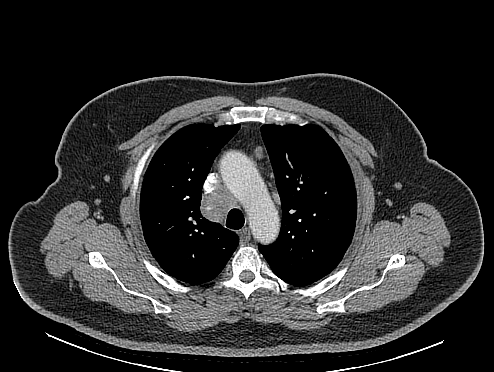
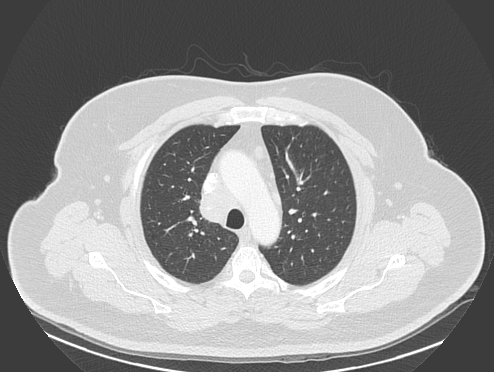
CT of the chest, transverse slice, shown in a soft-tissue window and a lung window.
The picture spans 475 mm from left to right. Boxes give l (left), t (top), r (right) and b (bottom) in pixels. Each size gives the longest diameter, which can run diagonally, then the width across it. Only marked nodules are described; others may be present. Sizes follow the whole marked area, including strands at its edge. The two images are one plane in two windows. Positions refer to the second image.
There is a solid lesion in the right upper lobe, against the mediastinum or hilum, measuring about 4.6 x 4.0 cm. It is of soft-tissue attenuation, about 40 HU. Position: l=200, t=178, r=242, b=225.